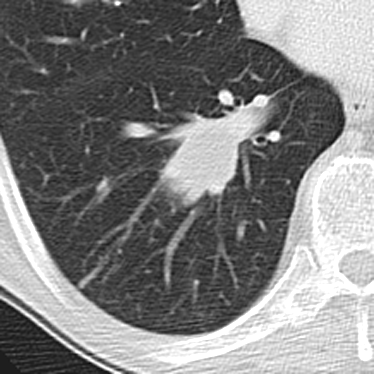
CT of the lungs, seven enlarged axial slices from top to bottom, lung window.
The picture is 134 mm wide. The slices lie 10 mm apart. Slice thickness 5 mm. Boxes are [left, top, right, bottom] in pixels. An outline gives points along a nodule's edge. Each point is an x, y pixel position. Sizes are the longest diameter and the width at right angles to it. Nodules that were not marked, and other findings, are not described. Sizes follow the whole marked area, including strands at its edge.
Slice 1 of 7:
There is a lesion in the lung, measuring about 48 x 28 mm. Its bounding box is [160, 105, 273, 203].
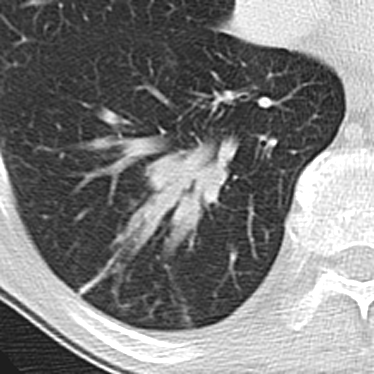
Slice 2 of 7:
It measures about 62 x 28 mm on this slice. Its outline runs through 234,138 227,144 186,149 149,167 142,210 98,232 95,239 129,239 134,244 161,231 196,229 203,208 217,199 227,167 236,158.
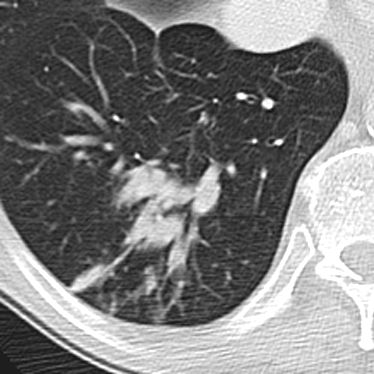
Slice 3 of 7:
The lesion measures about 48 x 38 mm here. Its bounding box is [113, 159, 225, 272].
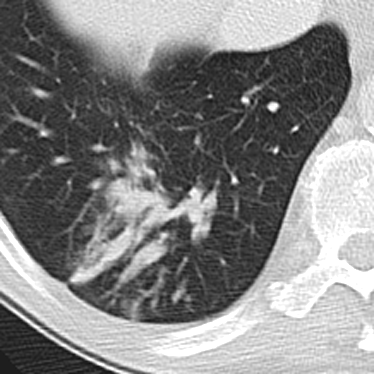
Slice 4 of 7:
About 66 x 40 mm here. Its bounding box is [63, 149, 220, 286].
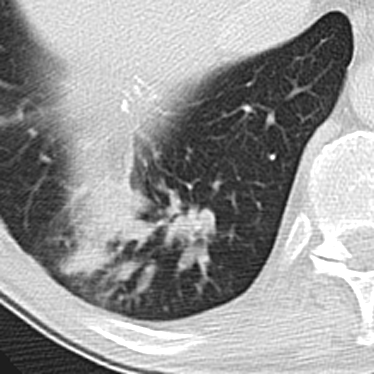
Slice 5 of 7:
The lesion measures about 58 x 24 mm here. Location on the image: [62, 206, 217, 275].
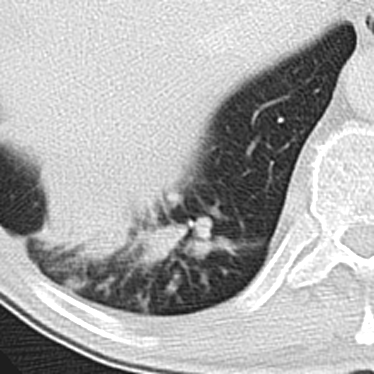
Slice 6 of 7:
At this level it is about 34 x 19 mm. Position: [130, 211, 215, 265].
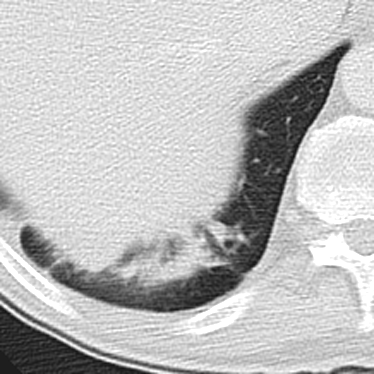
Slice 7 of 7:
It measures about 23 x 13 mm on this slice. Location on the image: [180, 211, 224, 267].
Summary: Lesion in the lung, up to 66 mm on these images.